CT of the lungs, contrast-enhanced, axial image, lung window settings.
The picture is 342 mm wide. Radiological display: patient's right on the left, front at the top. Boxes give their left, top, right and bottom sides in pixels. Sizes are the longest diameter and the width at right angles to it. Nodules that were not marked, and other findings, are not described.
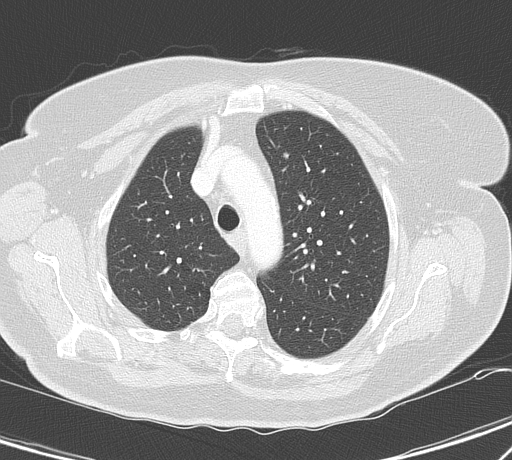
This slice shows a nodule of about 0.6 x 0.5 cm in the upper zone of the left lung, anteriorly, away from the chest wall. It lies within left=283, top=152, right=289, bottom=159.